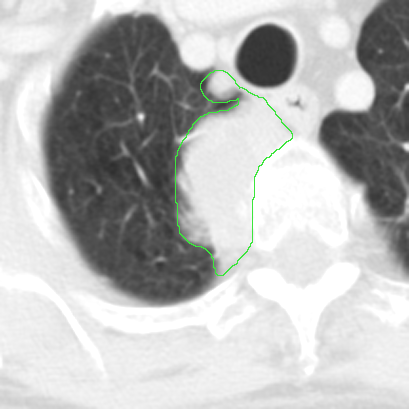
Chest CT, targeted axial image, lung window (level -550, width 1400 HU).
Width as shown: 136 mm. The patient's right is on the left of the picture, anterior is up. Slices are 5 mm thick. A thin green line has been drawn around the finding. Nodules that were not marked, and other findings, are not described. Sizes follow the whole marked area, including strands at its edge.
There is an irregular mass or group of merging nodules in the lung, abutting the mediastinal or hilar structures, measuring about 67 x 39 mm. It is dense throughout, with no ground-glass part.